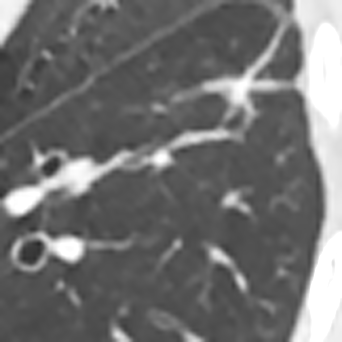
Thoracic CT, four enlarged axial slices from top to bottom, lung window settings.
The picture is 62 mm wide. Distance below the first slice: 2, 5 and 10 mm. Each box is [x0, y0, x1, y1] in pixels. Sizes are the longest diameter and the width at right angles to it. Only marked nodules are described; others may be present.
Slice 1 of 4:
A solid nodule is seen in the lung; it measures about 0.7 x 0.6 cm on this slice. Its bounding box is [224, 72, 252, 109].
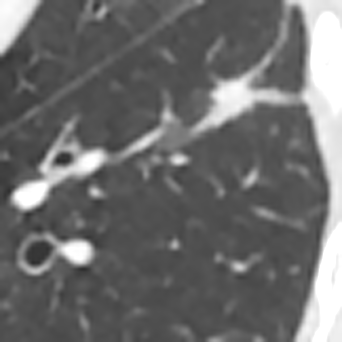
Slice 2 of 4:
The nodule measures about 1.1 x 0.8 cm here. It is dense throughout, with no ground-glass part. Position: [211, 76, 257, 126].
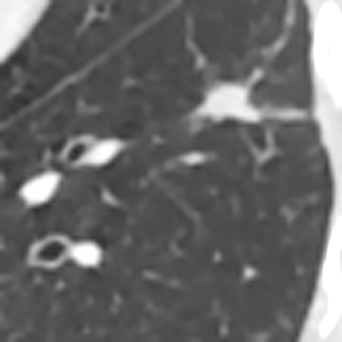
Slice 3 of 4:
At this level it is about 1.1 x 0.8 cm. Location on the image: [199, 84, 257, 124].
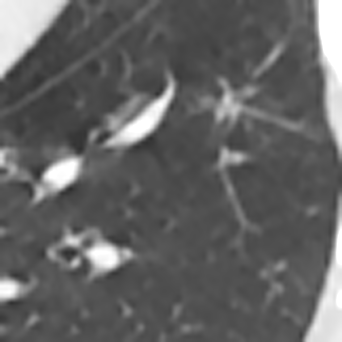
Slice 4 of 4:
The nodule measures about 0.6 x 0.5 cm here. This slice passes near its lower edge. Its bounding box is [215, 90, 244, 121].
Summary: Solid nodule in the lung. It has a volume of about 530 mm³ and a craniocaudal extent of 11 mm.